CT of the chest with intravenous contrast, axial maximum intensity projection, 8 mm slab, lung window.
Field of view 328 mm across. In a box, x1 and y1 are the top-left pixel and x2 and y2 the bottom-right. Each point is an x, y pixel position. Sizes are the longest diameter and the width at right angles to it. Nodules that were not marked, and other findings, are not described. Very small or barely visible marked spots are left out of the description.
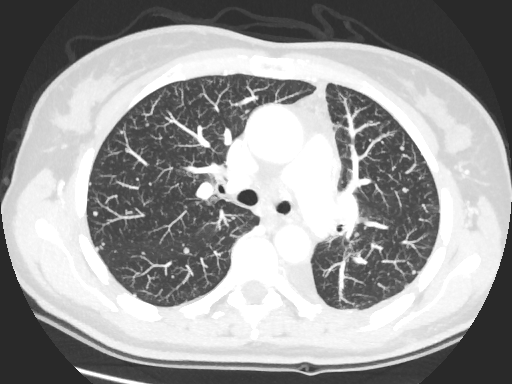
Description: This projection shows at least eight nodules. (1) 4 mm nodule in the mid zone of the right lung, at (96, 213). (2) 8 by 5 mm cluster of touching nodules or irregular nodule in the right mid zone, posterior, within x1=95 y1=242 x2=105 y2=252. (3) 3 mm nodule in the mid zone of the right lung, anteriorly, at (121, 132). (4) Nodule, 3 mm, in the right mid lung, posterior, at (143, 253). (5) Nodule, 8 by 5 mm, in the mid zone of the right lung, posterior, within x1=183 y1=244 x2=190 y2=254. (6) 4 mm nodule in the right mid zone, at (233, 217). (7) 3 mm nodule in the left lung, at (403, 148). (8) 4 mm nodule in the left lung, posteriorly, at (414, 272).
Conclusion: Multiple pulmonary nodules in both lungs, up to 8 mm here.